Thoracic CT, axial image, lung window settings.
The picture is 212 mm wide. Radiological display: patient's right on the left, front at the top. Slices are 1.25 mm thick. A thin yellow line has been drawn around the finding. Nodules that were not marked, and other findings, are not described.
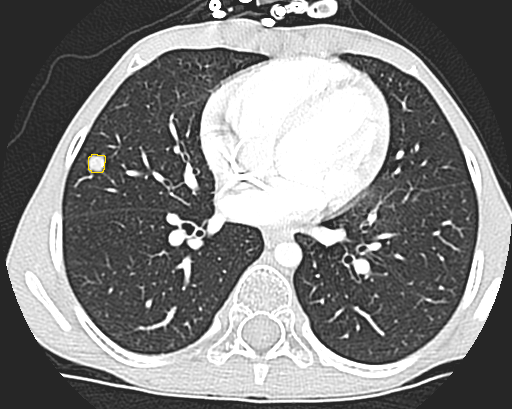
On this image: Solid nodule in the right lung, about 8 mm.